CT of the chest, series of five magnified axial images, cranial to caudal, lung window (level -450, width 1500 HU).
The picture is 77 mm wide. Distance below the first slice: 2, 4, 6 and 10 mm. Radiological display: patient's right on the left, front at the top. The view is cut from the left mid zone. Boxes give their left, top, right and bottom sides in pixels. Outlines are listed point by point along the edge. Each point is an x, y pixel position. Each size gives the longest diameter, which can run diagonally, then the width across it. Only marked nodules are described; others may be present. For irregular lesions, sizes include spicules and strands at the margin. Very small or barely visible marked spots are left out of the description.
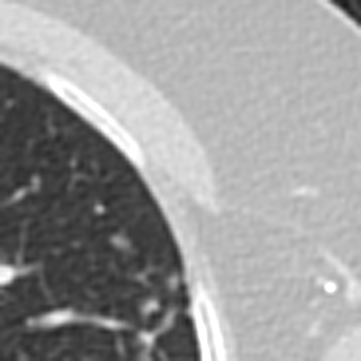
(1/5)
There is a lung nodule in the mid zone of the left lung, measuring about 0.5 x 0.3 cm. This slice passes near its upper edge. Location on the image: left=111, top=236, right=132, bottom=251.
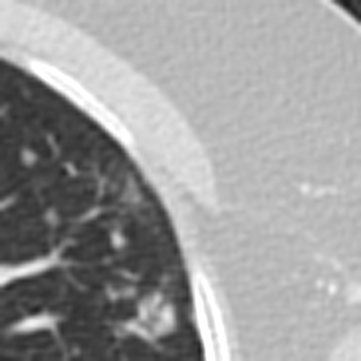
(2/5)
At least six nodules are seen on this slice. (1) Lung nodule, 0.4 x 0.3 cm, in the left lung, within left=24, top=152, right=39, bottom=166. (2) Lung nodule, 0.4 x 0.2 cm, in the left lung, within left=48, top=212, right=61, bottom=225. (3) 0.5 x 0.4 cm lung nodule in the left mid lung, within left=111, top=230, right=130, bottom=249. (4) Cluster of touching nodules or irregular nodule, 0.7 x 0.4 cm, in the left lung, within left=107, top=286, right=138, bottom=304. (5) 0.6 x 0.4 cm cluster of touching nodules or irregular nodule in the left mid lung, within left=125, top=177, right=142, bottom=201. (6) 1.0 x 0.8 cm lung nodule in the left lung, within left=139, top=294, right=177, bottom=336.
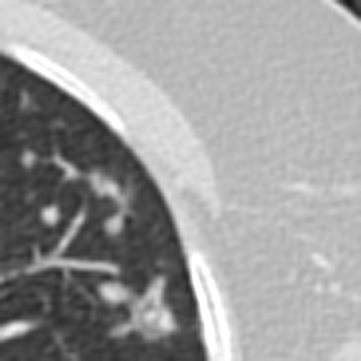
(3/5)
At least five nodules are seen on this slice. (1) 0.4 x 0.3 cm lung nodule in the left lung, within left=24, top=155, right=37, bottom=169. (2) Lung nodule, 0.5 x 0.4 cm, in the left lung, within left=44, top=208, right=62, bottom=229. (3) Lung nodule, 0.8 x 0.4 cm, in the left mid zone, within left=88, top=175, right=118, bottom=200. (4) 0.5 x 0.4 cm lung nodule in the left mid lung, within left=107, top=216, right=124, bottom=237. (5) 2.0 x 1.7 cm irregular nodule or cluster of touching nodules in the left lung, close to the pleura, within left=99, top=278, right=181, bottom=344.
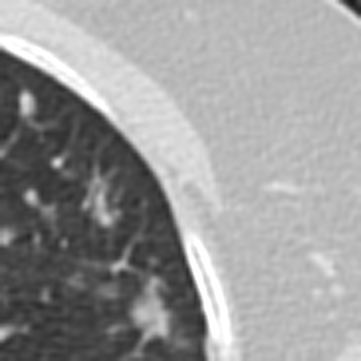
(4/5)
This slice shows at least six nodules. (1) 0.7 x 0.5 cm lung nodule in the left lung, within left=20, top=91, right=39, bottom=121. (2) 0.8 x 0.4 cm cluster of touching nodules or irregular nodule in the left lung, away from the chest wall, within left=24, top=190, right=55, bottom=217. (3) 0.4 x 0.3 cm lung nodule in the left lung, within left=69, top=274, right=85, bottom=289. (4) Irregular nodule or cluster of touching nodules, 1.2 x 0.8 cm, in the left mid zone, within left=84, top=179, right=122, bottom=233. (5) 0.5 x 0.4 cm lung nodule in the left lung, within left=97, top=286, right=120, bottom=300. (6) 1.4 x 1.0 cm cluster of touching nodules or irregular nodule in the left lung, within left=131, top=278, right=174, bottom=344.
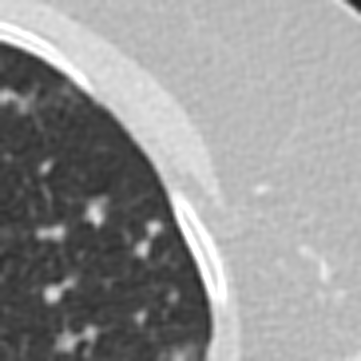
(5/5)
At least five nodules are seen on this slice. (1) Lung nodule, 0.6 x 0.3 cm, in the left lung, away from the chest wall, within left=37, top=228, right=66, bottom=241. (2) 0.8 x 0.5 cm lung nodule in the left lung, surrounded by aerated lung, within left=44, top=278, right=78, bottom=308. (3) Irregular nodule or cluster of touching nodules, 0.8 x 0.5 cm, in the left lung, surrounded by aerated lung, within left=60, top=326, right=98, bottom=355. (4) Lung nodule, 0.8 x 0.6 cm, in the mid zone of the left lung, within left=83, top=198, right=110, bottom=229. (5) Cluster of touching nodules or irregular nodule, 0.8 x 0.4 cm, in the left lung, subpleural, outline (159, 222) (147, 224) (146, 240) (132, 251) (142, 261) (149, 260) (151, 242) (165, 232).
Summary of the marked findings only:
These slices show multiple nodules in the left lung.